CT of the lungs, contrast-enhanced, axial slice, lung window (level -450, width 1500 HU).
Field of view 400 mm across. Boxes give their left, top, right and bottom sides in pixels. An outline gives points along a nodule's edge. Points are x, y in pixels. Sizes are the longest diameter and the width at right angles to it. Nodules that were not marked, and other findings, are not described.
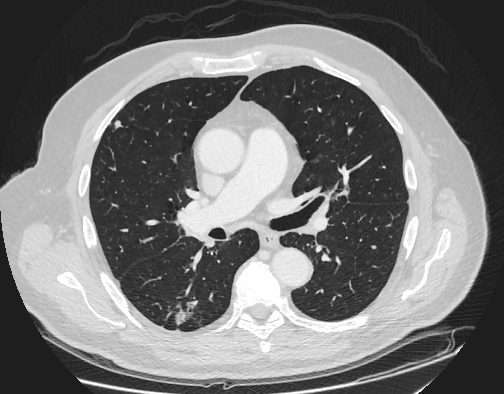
This slice shows two pulmonary nodules. (1) 6 mm nodule in the right mid lung, anterior, subpleural, within left=114, top=121, right=121, bottom=127. (2) Solid nodule, 15 by 10 mm, in the right mid zone, posterior, outline (191, 313) (186, 314) (185, 310) (179, 312) (176, 317) (176, 324) (177, 325) (183, 324) (189, 318).